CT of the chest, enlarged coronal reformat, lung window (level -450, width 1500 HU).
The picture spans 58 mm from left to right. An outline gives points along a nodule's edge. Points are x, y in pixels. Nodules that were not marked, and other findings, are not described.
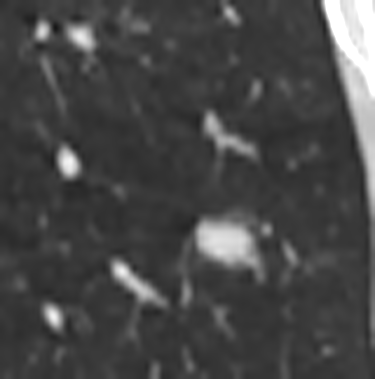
{"findings": "This plane shows a nodule of about 1.2 x 0.9 cm in the lung.", "position": "Its edge follows 201,222 197,242 205,257 224,265 265,262 265,237 249,218.", "impression": "1.2 cm nodule in the lung."}